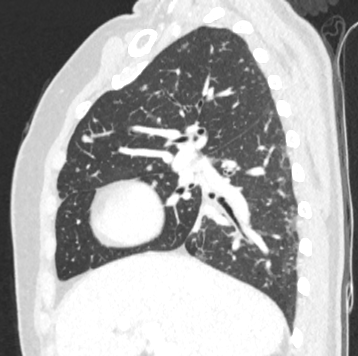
CT of the chest, sagittal reconstruction, lung window settings.
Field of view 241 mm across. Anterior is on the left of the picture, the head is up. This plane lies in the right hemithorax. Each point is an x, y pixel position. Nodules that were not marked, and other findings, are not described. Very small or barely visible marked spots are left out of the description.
FINDINGS: This plane shows at least four nodules. (1) 0.8 x 0.5 cm solid lung nodule in the right lung, anterior, at (85, 138). (2) Lung nodule, 0.5 x 0.3 cm, in the right upper zone, anteriorly, at (94, 120). (3) 0.5 x 0.4 cm lung nodule in the right mid lung, at (149, 167). (4) Lung nodule, 0.2 x 0.2 cm, in the right upper lung, posteriorly, at (243, 87).
IMPRESSION: Multiple pulmonary nodules, up to 0.8 cm here.